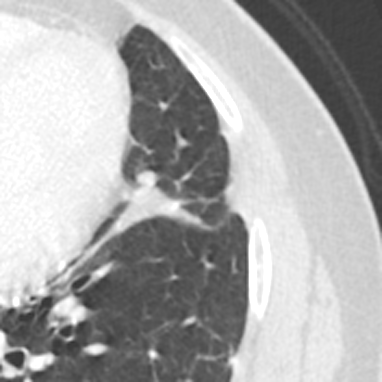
CT of the chest, axial slice, magnified, lung window (level -600, width 1600 HU).
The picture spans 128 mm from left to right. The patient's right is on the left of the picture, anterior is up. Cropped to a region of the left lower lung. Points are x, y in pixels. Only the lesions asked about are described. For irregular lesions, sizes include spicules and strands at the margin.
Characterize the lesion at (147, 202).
Irregular nodule or cluster of touching nodules in the lower zone of the left lung, about 2.5 x 1.8 cm.